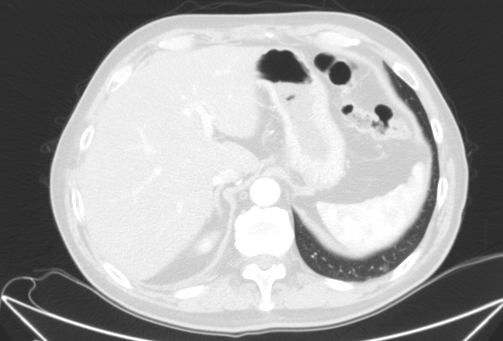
Chest CT with intravenous contrast, axial image, lung window settings.
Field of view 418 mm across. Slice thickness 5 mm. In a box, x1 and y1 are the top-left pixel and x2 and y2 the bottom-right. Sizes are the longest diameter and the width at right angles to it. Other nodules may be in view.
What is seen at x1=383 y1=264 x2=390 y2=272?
Round nodule in the left lower lung, posterior, against the costal pleura, about 7 mm.